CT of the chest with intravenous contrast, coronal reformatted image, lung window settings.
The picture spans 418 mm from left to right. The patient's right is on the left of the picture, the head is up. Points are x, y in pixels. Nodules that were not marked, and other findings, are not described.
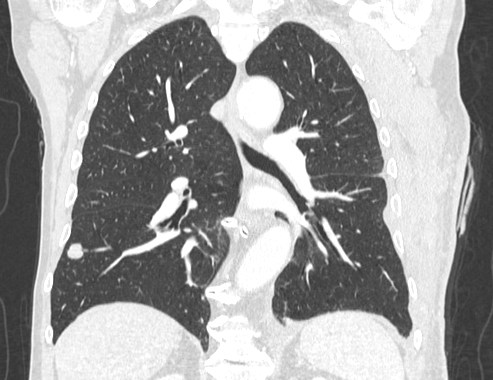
A round solid lung nodule is seen in the right lung; it measures about 16 x 14 mm on this plane. Location on the image: (76, 251).